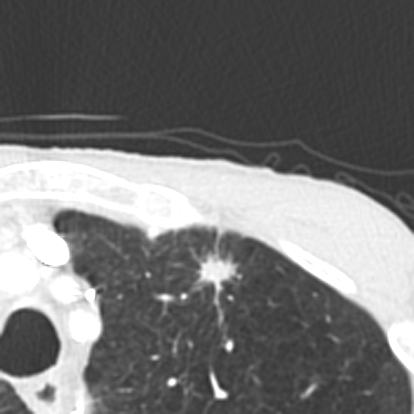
CT of the chest, enlarged axial slice, lung window settings.
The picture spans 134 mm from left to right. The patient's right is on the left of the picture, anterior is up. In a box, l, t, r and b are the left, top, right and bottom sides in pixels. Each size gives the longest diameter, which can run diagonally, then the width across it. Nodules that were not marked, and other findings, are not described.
Findings: A solid nodule is seen in the lung; it measures about 1.4 x 1.3 cm on this slice. It lies within l=198, t=254, r=240, b=293.